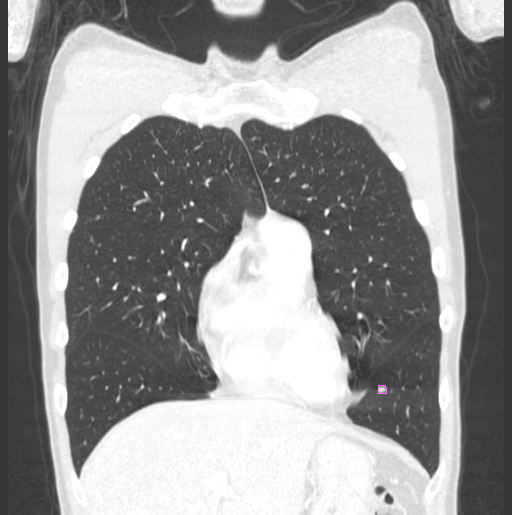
CT of the lungs, coronal reformat, lung window settings.
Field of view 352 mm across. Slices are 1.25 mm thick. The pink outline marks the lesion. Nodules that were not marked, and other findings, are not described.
A nodule is seen in the left lower zone; it measures about 6 mm on this plane.